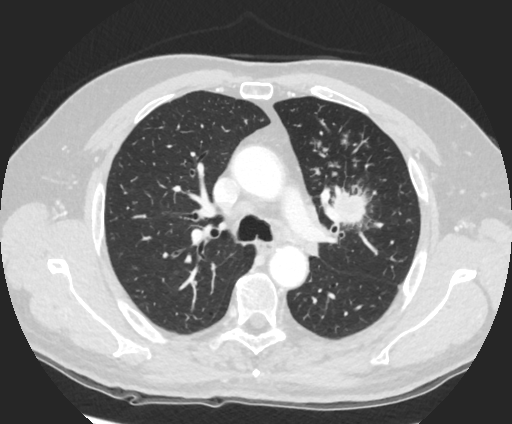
CT of the chest, contrast-enhanced, transverse slice, lung window (level -500, width 1500 HU).
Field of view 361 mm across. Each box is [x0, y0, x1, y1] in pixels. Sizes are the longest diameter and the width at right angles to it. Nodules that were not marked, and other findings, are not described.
There is a solid lung nodule in the left lung, measuring about 26 by 24 mm. Position: [334, 191, 366, 223].